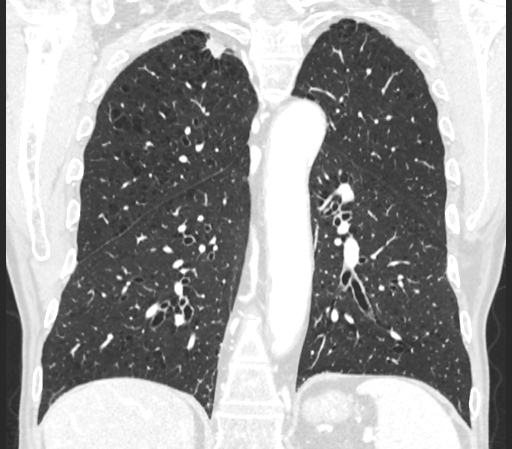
CT of the lungs, coronal reconstruction, lung window (level -550, width 1400 HU).
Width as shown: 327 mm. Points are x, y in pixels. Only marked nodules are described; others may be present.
This plane shows a solid lung nodule of about 1.4 x 1.1 cm in the right apical lung. Location on the image: (217, 48).